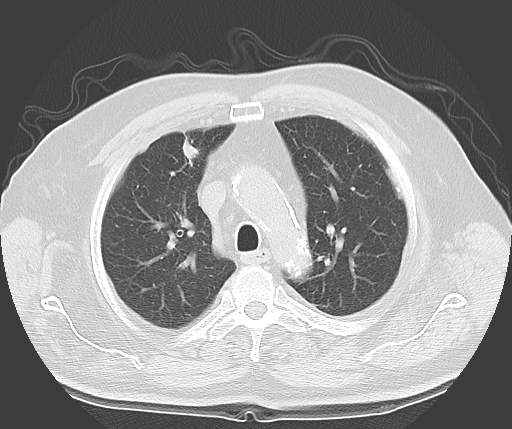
CT of the chest, axial slice, lung window settings.
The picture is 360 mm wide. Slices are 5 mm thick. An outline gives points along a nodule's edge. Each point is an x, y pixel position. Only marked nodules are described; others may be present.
On this image: An irregularly shaped solid nodule is seen in the upper zone of the right lung, anterior; it measures about 16 by 11 mm on this slice. Outline: (187, 137) (184, 141) (184, 154) (191, 159) (200, 154) (189, 144).